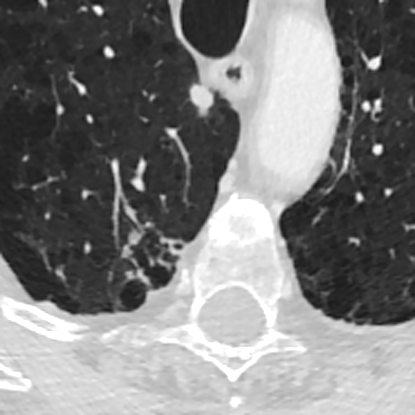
Chest CT, six enlarged axial slices from top to bottom, lung window.
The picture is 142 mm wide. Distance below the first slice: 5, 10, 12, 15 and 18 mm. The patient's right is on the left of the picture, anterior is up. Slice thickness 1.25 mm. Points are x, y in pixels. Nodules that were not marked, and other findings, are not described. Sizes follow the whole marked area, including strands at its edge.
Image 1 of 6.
There are two pulmonary nodules on this slice. (1) 11 by 6 mm solid nodule, at (135, 239). (2) 12 by 9 mm solid nodule, at (203, 98).
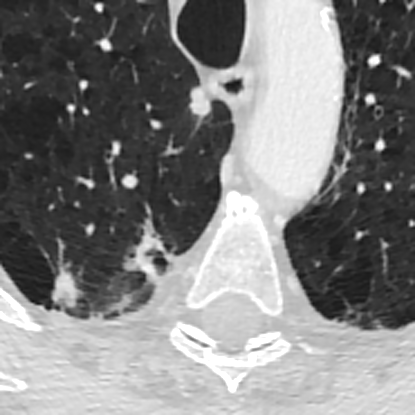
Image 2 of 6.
At least three nodules are seen on this slice. (1) Solid nodule, 15 by 10 mm, close to the pleura, at (66, 293). (2) 22 by 14 mm cluster of touching nodules or irregular nodule, at (143, 261). (3) Solid nodule, 11 by 7 mm, at (200, 107).
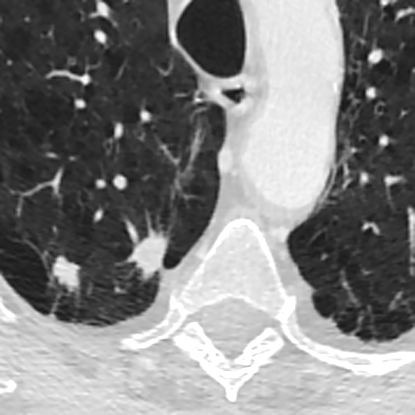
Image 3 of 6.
This slice shows two pulmonary nodules. (1) 14 by 9 mm solid nodule, at (69, 276). (2) 18 by 12 mm solid nodule, at (148, 256).
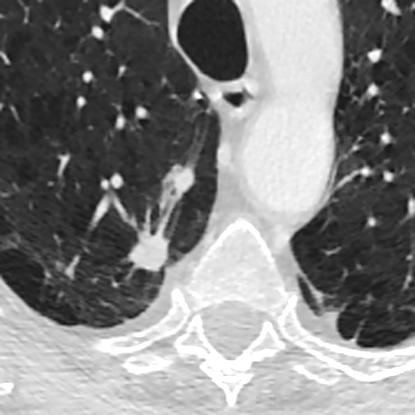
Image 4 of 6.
There are three pulmonary nodules on this slice. (1) 17 by 15 mm solid nodule, at (150, 254). (2) 5 by 2 mm nodule, surrounded by aerated lung, at (166, 193). (3) 10 by 9 mm nodule, surrounded by aerated lung, at (182, 178).
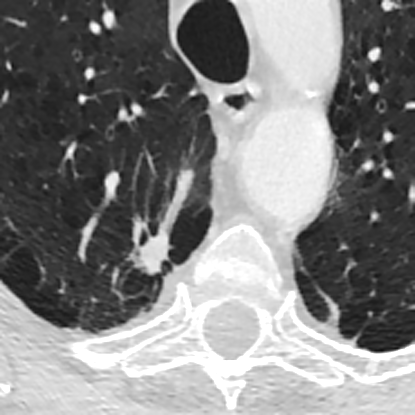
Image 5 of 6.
There is a solid nodule in the lung, measuring about 16 by 11 mm.
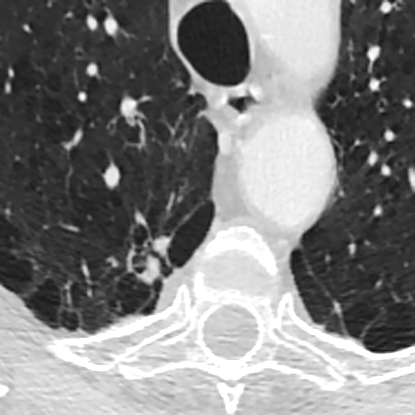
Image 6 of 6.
There are two pulmonary nodules on this slice. (1) 10 by 8 mm solid nodule, at (153, 272). (2) Solid nodule, 8 by 6 mm, at (160, 245).
IMPRESSION: Multiple pulmonary nodules.